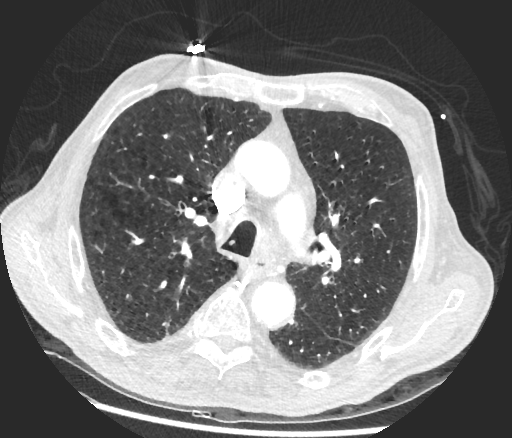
Chest CT with intravenous contrast, four axial slices from top to bottom, lung window settings.
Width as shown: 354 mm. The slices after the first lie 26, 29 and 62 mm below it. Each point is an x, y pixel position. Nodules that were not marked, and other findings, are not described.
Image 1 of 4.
No nodule is recorded at this level.
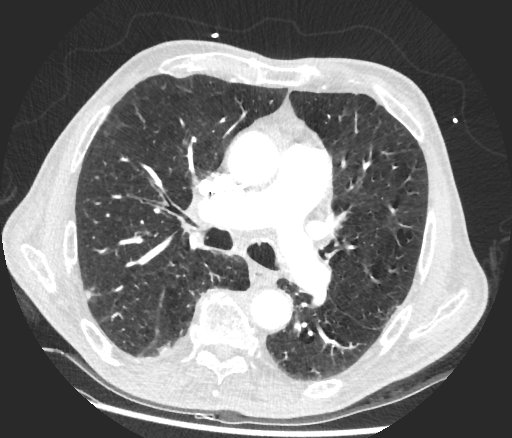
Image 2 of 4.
A solid nodule is seen in the right lung, posteriorly; it measures about 7 x 4 mm on this slice. It lies at (88, 294).
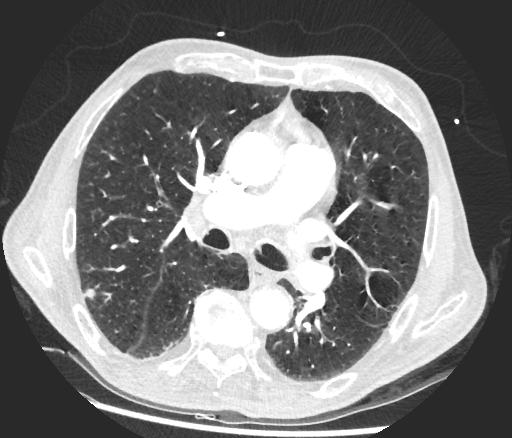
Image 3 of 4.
At this level it is about 7 mm. It is largest on this slice. It is of uniform soft-tissue density and hides the vessels within it. Position: (91, 293).
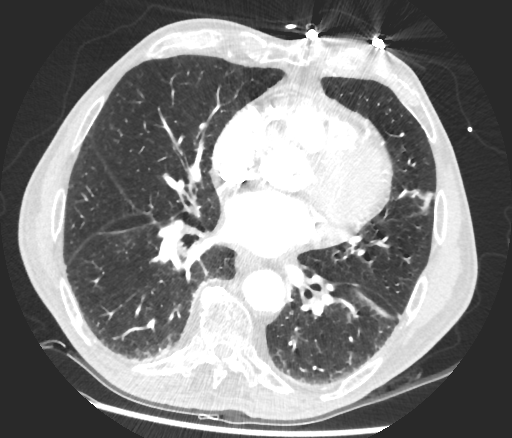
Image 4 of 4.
No nodule is recorded at this level.
IMPRESSION: Solid nodule in the right lung. It has a volume of about 270 mm³ and a craniocaudal extent of 9 mm.